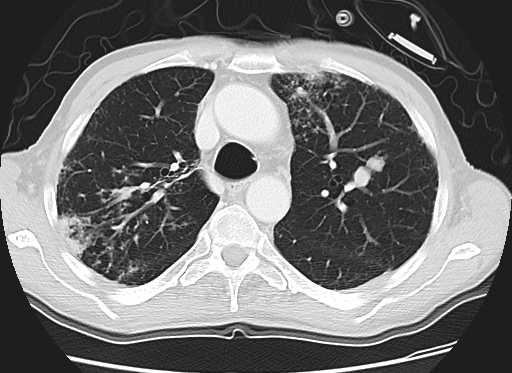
CT of the chest, an overview slice, then enlarged views.
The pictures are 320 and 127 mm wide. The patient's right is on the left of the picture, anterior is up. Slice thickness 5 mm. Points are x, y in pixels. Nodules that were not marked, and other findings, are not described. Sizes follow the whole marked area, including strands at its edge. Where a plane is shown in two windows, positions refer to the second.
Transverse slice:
This slice shows at least five nodules. (1) Lesion, 30 by 21 mm, in the right upper zone, posterior, at (72, 228). (2) 19 by 10 mm irregular nodule or cluster of touching nodules in the upper zone of the right lung, away from the chest wall, at (126, 193). (3) 11 by 8 mm lesion in the left upper lobe, anterior, at (299, 93). (4) 28 by 10 mm cluster of touching nodules or irregular nodule in the left upper lobe, anteriorly, at (313, 79). (5) 33 by 13 mm mass in the left upper lobe, away from the chest wall, at (361, 178).
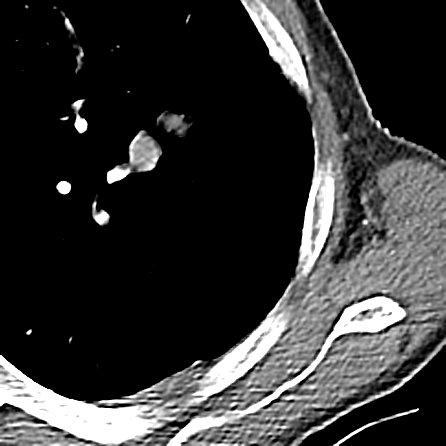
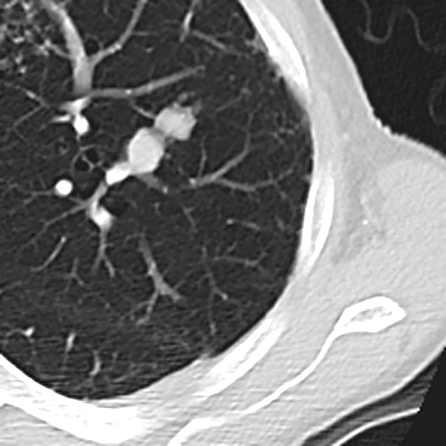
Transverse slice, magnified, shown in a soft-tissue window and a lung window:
A mass is seen in the lung, surrounded by aerated lung; it measures about 33 by 13 mm on this slice.
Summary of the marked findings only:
Multiple pulmonary lesions in both lungs.